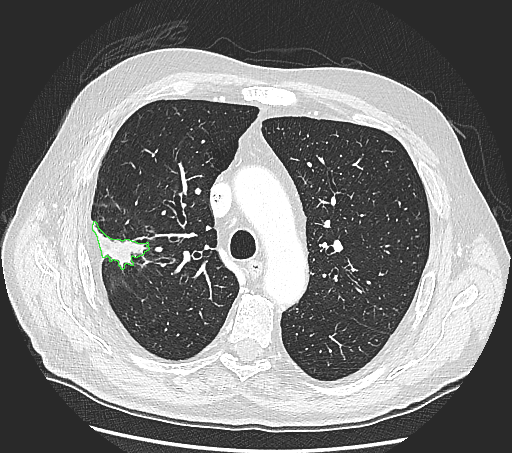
Chest CT, axial image, lung window.
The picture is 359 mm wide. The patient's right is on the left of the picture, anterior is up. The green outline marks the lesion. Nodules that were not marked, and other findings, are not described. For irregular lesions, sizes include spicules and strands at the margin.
A solid mass is seen in the upper zone of the right lung; it measures about 42 x 24 mm on this slice.